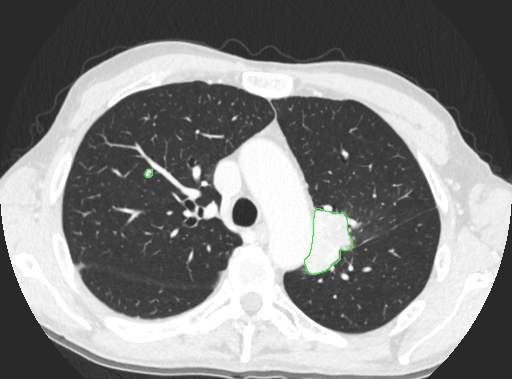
Chest CT with intravenous contrast, transverse slice, lung window.
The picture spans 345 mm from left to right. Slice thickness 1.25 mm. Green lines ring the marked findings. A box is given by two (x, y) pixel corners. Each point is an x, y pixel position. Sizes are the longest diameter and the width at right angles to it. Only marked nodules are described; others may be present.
Description: There are two pulmonary lesions on this slice. (1) Nodule, 5 mm, in the right upper lung, surrounded by aerated lung, at (149, 172). (2) Solid mass, 45 x 32 mm, in the left upper lung, within (305, 209)-(351, 273).
Summary: Multiple pulmonary lesions in both lungs, up to 45 mm here.